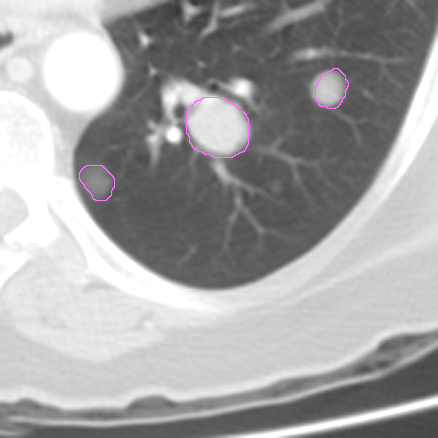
Thoracic CT, enlarged axial slice, lung window.
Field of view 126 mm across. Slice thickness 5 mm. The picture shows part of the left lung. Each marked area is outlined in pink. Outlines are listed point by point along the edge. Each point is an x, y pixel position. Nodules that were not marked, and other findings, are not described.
Findings: Three nodules are seen on this slice. (1) Nodule, 1.1 x 0.8 cm, in the left lung, outline 85,168 81,173 82,180 94,197 105,198 112,186 111,177 101,167. (2) 1.9 x 1.6 cm solid nodule in the left lung, surrounded by aerated lung, outline 191,108 188,132 195,147 214,155 231,155 243,149 246,119 232,105 222,99 204,99. (3) Nodule, 1.1 x 0.8 cm, in the left lung, away from the chest wall, outline 337,70 324,75 317,87 321,104 334,106 343,95 346,83.
Summary: Three pulmonary nodules, the largest 1.9 cm on this slice.